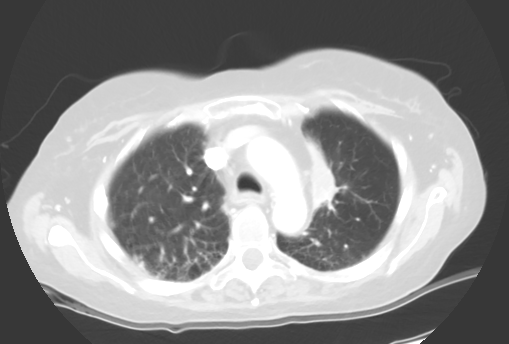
CT of the chest, contrast-enhanced, transverse slice, lung window settings.
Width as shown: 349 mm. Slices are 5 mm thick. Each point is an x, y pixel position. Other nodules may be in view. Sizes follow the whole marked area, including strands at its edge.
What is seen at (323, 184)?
Solid mass in the left lung, about 46 by 18 mm.